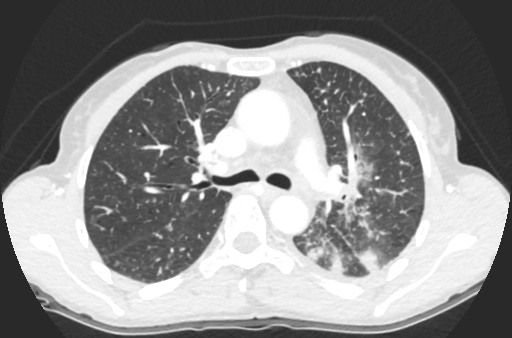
CT of the lungs, contrast-enhanced, series of six axial images, cranial to caudal, lung window (level -550, width 1400 HU).
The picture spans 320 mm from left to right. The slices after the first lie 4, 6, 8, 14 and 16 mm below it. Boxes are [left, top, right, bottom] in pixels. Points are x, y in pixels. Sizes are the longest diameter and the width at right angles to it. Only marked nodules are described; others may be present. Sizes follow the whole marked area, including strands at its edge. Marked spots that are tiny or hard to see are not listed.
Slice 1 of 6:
This slice shows at least four nodules. (1) Nodule, 0.4 x 0.4 cm, in the right lung, posterior, surrounded by aerated lung, within [167, 226, 173, 231]. (2) Lesion, 1.0 x 0.8 cm, in the left lung, posterior, within [308, 249, 323, 261]. (3) Irregular nodule or cluster of touching nodules, 1.3 x 1.2 cm, in the left lung, posteriorly, within [329, 254, 348, 273]. (4) Lesion, 1.7 x 1.2 cm, in the left lung, posterior, within [359, 246, 379, 273].
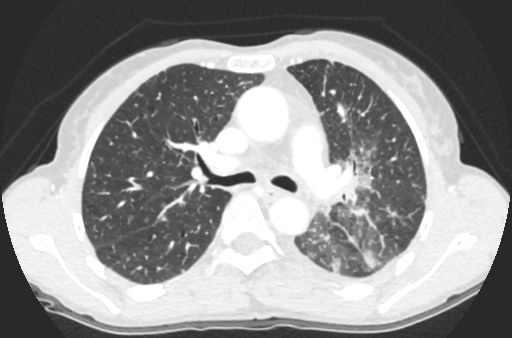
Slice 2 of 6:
This slice shows three pulmonary nodules. (1) 0.3 x 0.2 cm nodule in the right lung, peripheral, at (95, 175). (2) 0.9 x 0.7 cm lesion in the left lung, posterior, within [331, 258, 342, 272]. (3) 1.2 x 0.8 cm lesion in the left lung, posteriorly, within [362, 250, 376, 267].
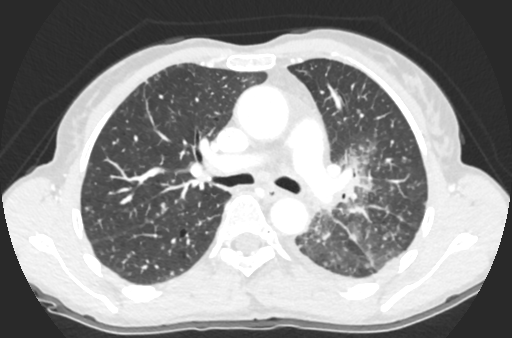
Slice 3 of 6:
At least two nodules are seen on this slice. (1) 0.2 x 0.2 cm nodule in the right mid zone, peripheral, at (87, 208). (2) 0.3 x 0.3 cm nodule in the mid zone of the right lung, posteriorly, at (172, 273).
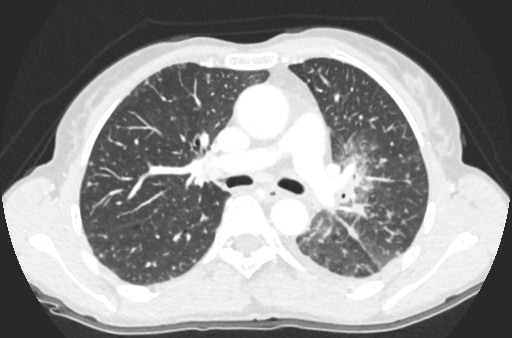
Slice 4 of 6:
Nodule in the right mid zone, subpleural, about 0.3 x 0.3 cm. Position: (89, 184).
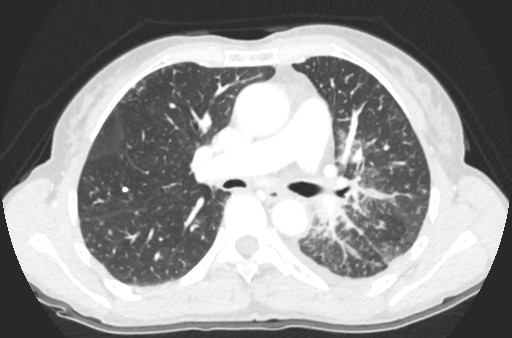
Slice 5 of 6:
Two nodules are seen on this slice. (1) 0.4 x 0.3 cm nodule in the mid zone of the right lung, posteriorly, surrounded by aerated lung, at (110, 232). (2) 0.3 x 0.3 cm nodule in the mid zone of the left lung, at (424, 191).
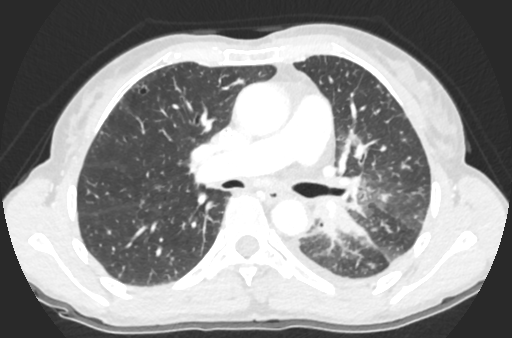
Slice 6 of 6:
At least two lesions are seen on this slice. (1) 3.6 x 2.6 cm irregular mass or group of merging nodules in the left lung, posteriorly, within [317, 205, 367, 239]. (2) 0.6 x 0.4 cm nodule in the left mid zone, within [381, 195, 387, 203].
Impression: Multiple pulmonary lesions in both lungs.